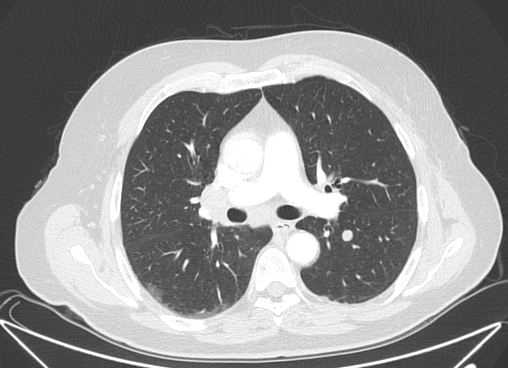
CT of the lungs with intravenous contrast, an overview slice, then enlarged views.
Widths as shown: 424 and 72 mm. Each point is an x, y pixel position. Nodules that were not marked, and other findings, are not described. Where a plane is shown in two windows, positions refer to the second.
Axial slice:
Solid lung nodule in the left mid zone, away from the chest wall, about 11 x 10 mm. Position: (348, 235).
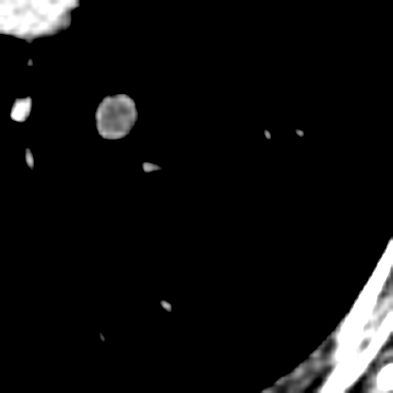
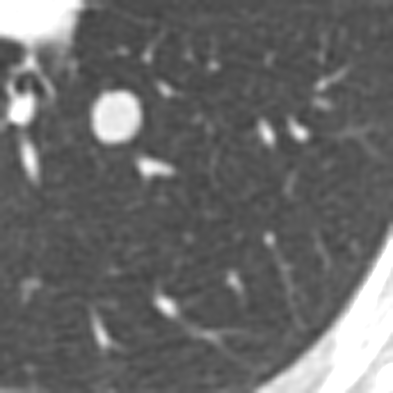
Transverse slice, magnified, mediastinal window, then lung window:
A rounded solid lung nodule is seen in the left mid lung, away from the chest wall; it measures about 11 x 10 mm on this slice.
Impression: Solid lung nodule in the mid zone of the left lung, up to 11 mm on these images.